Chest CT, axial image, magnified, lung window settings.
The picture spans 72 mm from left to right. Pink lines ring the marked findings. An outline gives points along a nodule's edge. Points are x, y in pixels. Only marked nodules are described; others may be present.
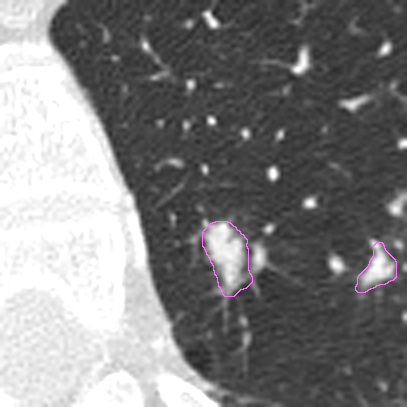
Two nodules are seen on this slice. (1) Solid nodule, 1.3 x 0.7 cm, surrounded by aerated lung, outline 216,223 205,231 204,245 224,293 233,294 250,281 245,240 229,224. (2) Solid nodule, 0.9 x 0.5 cm, outline 381,244 375,246 358,290 394,276 394,262.